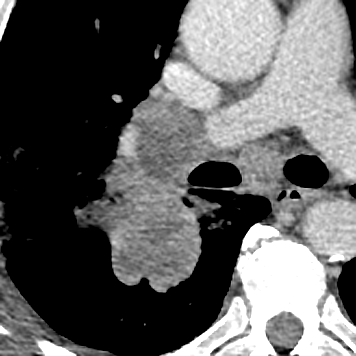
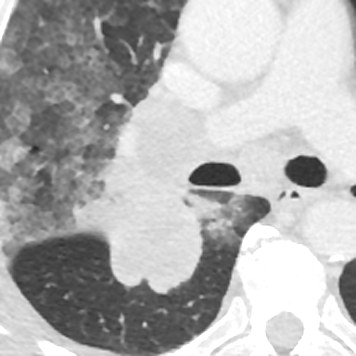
CT of the lungs, targeted axial slice, shown in a soft-tissue window and a lung window.
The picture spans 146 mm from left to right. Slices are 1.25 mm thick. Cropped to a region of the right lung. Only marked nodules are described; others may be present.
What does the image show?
Solid lung mass in the right lung, abutting the mediastinal or hilar structures, about 41 x 37 mm.
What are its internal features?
It is dense throughout, with no ground-glass part. It is of soft-tissue attenuation, about 40 HU.